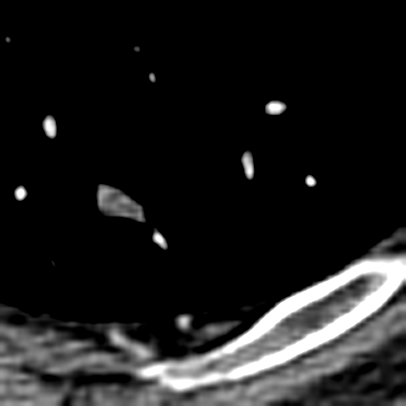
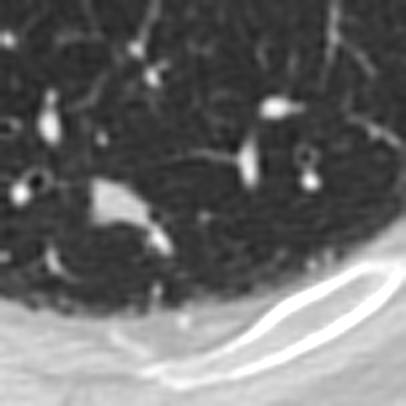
Thoracic CT, targeted transverse slice, mediastinal window, then lung window.
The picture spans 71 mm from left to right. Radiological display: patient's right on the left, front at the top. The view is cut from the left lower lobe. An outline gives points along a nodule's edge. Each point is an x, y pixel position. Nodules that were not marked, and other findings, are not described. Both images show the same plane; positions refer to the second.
A solid nodule is seen in the left lower lobe; it measures about 12 by 10 mm on this slice. Outline: 97,184 98,228 148,226 154,214 148,199 114,182.